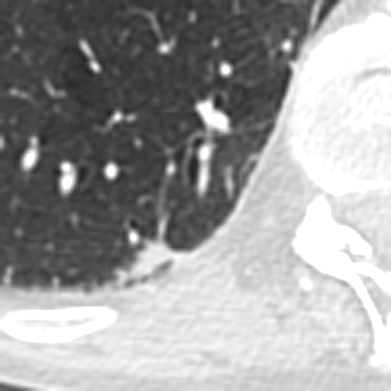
CT of the chest, axial slice, magnified, lung window settings.
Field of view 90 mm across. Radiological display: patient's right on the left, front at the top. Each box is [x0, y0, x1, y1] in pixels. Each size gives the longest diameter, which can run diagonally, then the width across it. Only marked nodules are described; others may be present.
{"findings": "This slice shows a solid nodule of about 14 by 6 mm in the lung.", "position": "Its bounding box is [127, 239, 176, 281]."}